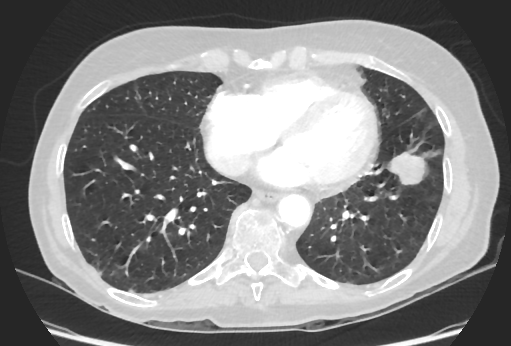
Chest CT with intravenous contrast, an overview slice, then enlarged views.
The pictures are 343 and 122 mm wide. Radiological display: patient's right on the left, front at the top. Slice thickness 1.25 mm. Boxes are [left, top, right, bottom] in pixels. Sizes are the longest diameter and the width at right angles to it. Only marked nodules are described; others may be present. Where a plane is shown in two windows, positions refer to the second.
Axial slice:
There is a solid nodule in the lower zone of the left lung, measuring about 23 x 21 mm. Its bounding box is [391, 153, 423, 184].
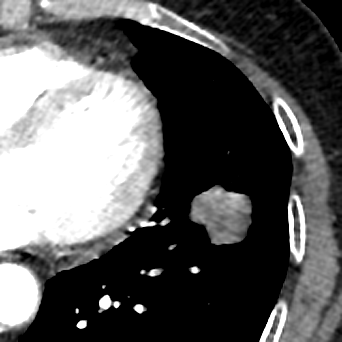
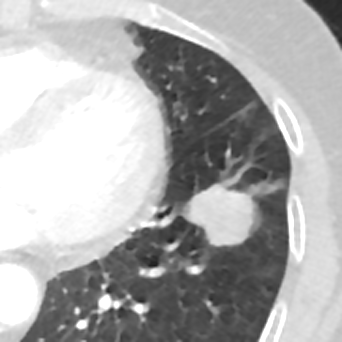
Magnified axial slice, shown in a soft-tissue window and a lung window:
A solid nodule is seen in the left lower zone; it measures about 23 x 21 mm on this slice. On the soft-tissue window it remains visible, about 60 HU. Position: [190, 186, 251, 245].
Impression: Solid nodule in the left lower zone, up to 23 mm on these images.